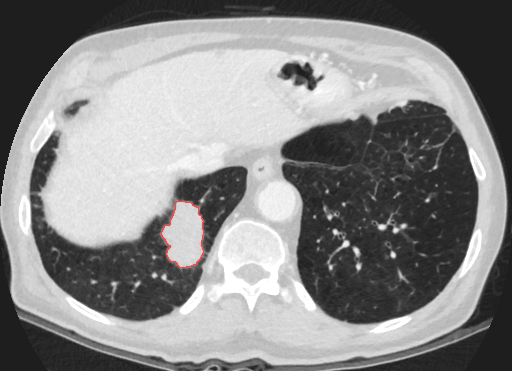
CT of the chest with intravenous contrast, axial image, lung window.
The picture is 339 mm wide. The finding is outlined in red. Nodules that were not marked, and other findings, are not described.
- Findings: There is a solid mass in the basal zone of the right lung, measuring about 4.3 x 2.8 cm.
- Appearance: It is of uniform soft-tissue density and hides the vessels within it.